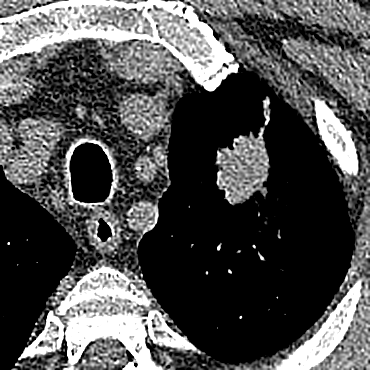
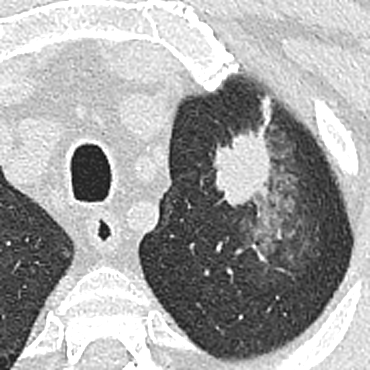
CT of the chest, targeted axial slice, shown in a soft-tissue window and a lung window.
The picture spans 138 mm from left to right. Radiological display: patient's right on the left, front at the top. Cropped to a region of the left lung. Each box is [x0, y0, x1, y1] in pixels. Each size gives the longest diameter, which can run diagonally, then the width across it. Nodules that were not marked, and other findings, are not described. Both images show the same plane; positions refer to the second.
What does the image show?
Solid nodule in the left lung, about 2.7 x 2.0 cm.
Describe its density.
On the soft-tissue window it remains visible, about 60 HU.
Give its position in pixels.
Position: [217, 137, 267, 203].